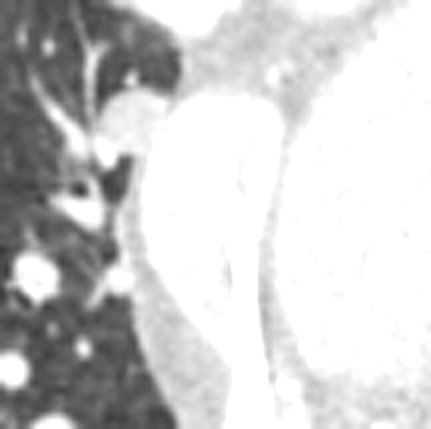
CT of the chest, targeted coronal reconstruction, lung window settings.
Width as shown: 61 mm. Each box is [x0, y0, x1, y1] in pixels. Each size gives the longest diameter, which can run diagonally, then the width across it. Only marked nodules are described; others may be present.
- Findings: This plane shows an oval solid nodule of about 1.1 x 0.8 cm in the lung.
- Appearance: It is of uniform soft-tissue density and hides the vessels within it.
- Position: It lies within [99, 84, 163, 153].